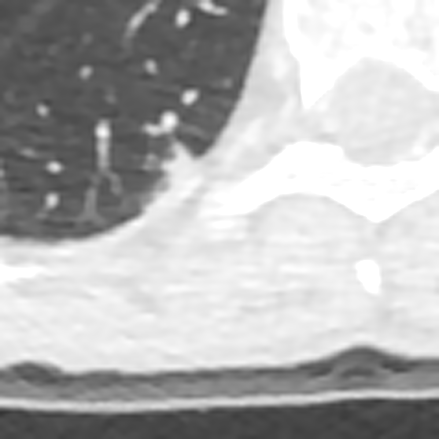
Thoracic CT, series of six enlarged axial images, cranial to caudal, lung window.
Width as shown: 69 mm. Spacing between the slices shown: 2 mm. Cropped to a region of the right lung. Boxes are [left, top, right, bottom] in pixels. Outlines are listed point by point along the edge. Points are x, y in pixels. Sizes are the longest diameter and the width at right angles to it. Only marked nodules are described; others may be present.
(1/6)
A solid nodule is seen in the right lung; it measures about 0.7 x 0.5 cm on this slice. It is larger on the slices below. Position: [166, 140, 198, 182].
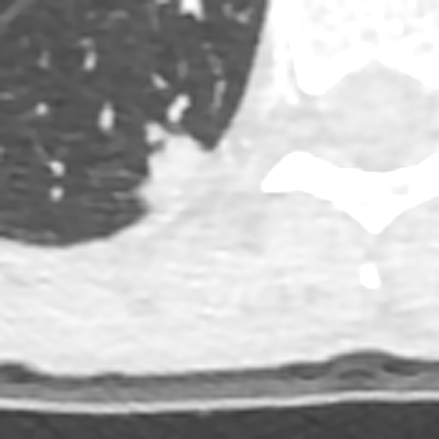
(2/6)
This slice shows a solid nodule of about 1.4 x 0.7 cm in the right lung. Its outline runs through 195,138 163,145 144,186 146,209 164,205 204,162 205,152.
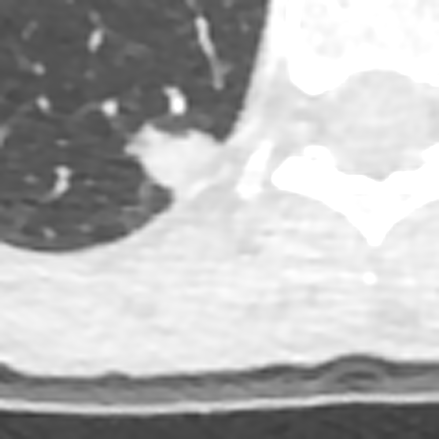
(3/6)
This slice shows a solid nodule of about 1.2 x 1.0 cm in the right lung. Its outline runs through 140,135 141,157 171,194 179,194 212,161 216,149 204,133 181,139 163,129 146,129.
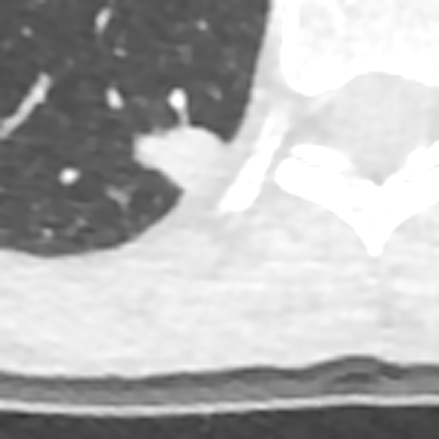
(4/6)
A solid nodule is seen in the right lung; it measures about 1.4 x 1.0 cm on this slice. It is dense throughout, with no ground-glass part. Its outline runs through 141,137 136,146 141,168 160,169 185,189 198,182 224,148 220,134 201,125.
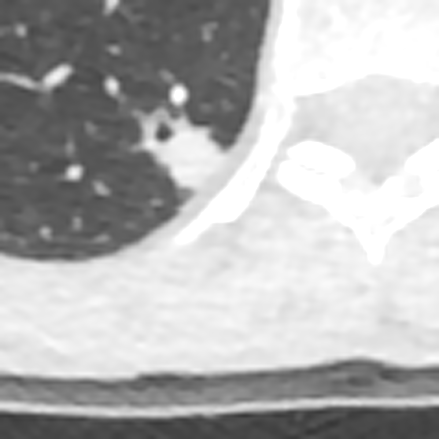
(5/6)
Solid nodule in the right lung, about 1.1 x 0.9 cm. Its edge follows 193,133 155,149 182,187 206,182 224,156.
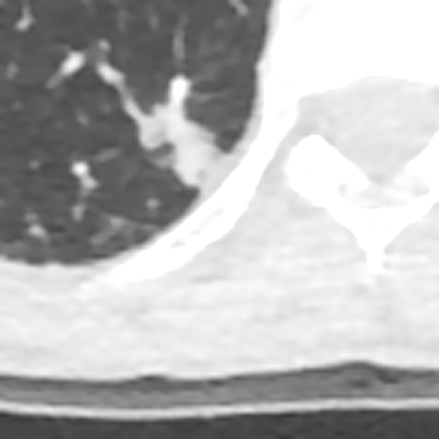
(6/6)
A solid nodule is seen in the right lung; it measures about 1.0 x 0.7 cm on this slice. Its edge follows 182,122 177,166 182,180 194,186 212,172 220,153 205,130.
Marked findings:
Solid nodule in the right lung. It measures 1.4 x 1.0 cm on its widest slice and 11 mm from top to bottom, volume about 750 mm³.